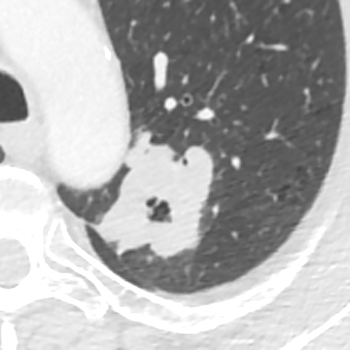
CT of the chest, targeted axial slice, lung window (level -600, width 1600 HU).
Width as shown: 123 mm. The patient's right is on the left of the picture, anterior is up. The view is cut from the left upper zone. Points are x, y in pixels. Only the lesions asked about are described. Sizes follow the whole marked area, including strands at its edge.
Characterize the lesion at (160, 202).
Solid mass in the left upper zone, about 48 x 42 mm.